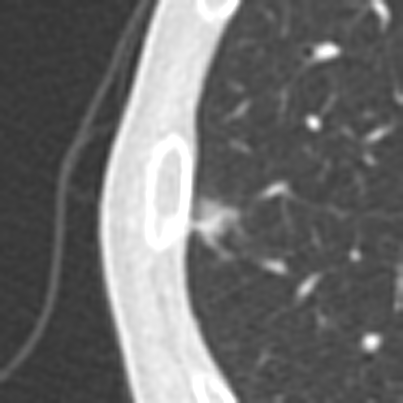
Thoracic CT, three magnified axial slices from top to bottom, lung window (level -600, width 1500 HU).
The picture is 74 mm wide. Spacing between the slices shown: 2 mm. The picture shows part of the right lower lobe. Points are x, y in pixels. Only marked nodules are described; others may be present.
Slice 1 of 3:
An irregular nodule or cluster of touching nodules is seen in the right lower lobe; it measures about 9 mm on this slice. Location on the image: (224, 215).
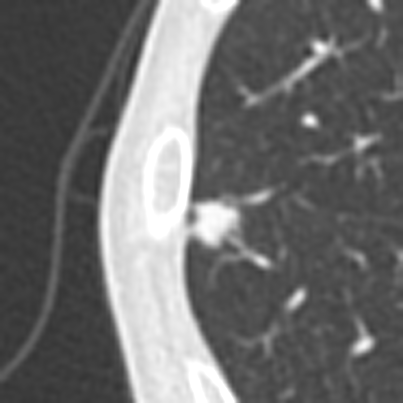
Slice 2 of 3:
A solid lung nodule is seen in the right lower lobe, in contact with the chest wall pleura; it measures about 10 by 8 mm on this slice. It is of uniform soft-tissue density and hides the vessels within it.
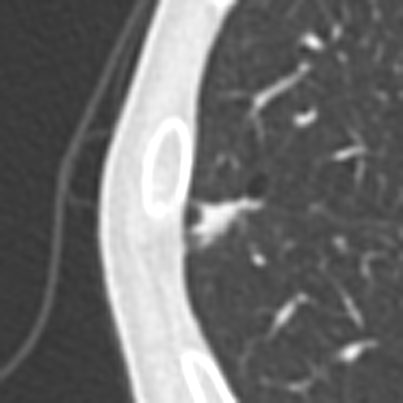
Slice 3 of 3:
This slice shows an irregular solid lung nodule of about 15 by 8 mm in the right lower lobe, against the costal pleura.
IMPRESSION: Solid lung nodule in the right lower lobe, up to 15 mm on these images.